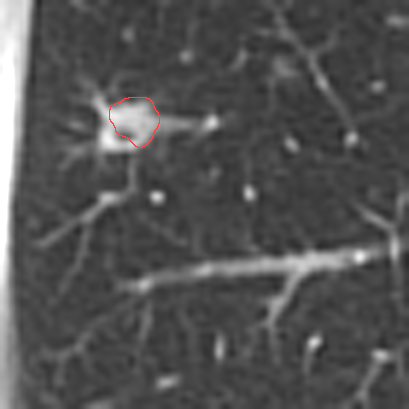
Thoracic CT, targeted axial slice, lung window settings.
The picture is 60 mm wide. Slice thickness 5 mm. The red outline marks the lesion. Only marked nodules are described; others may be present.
There is a nodule in the lung, measuring about 7 mm.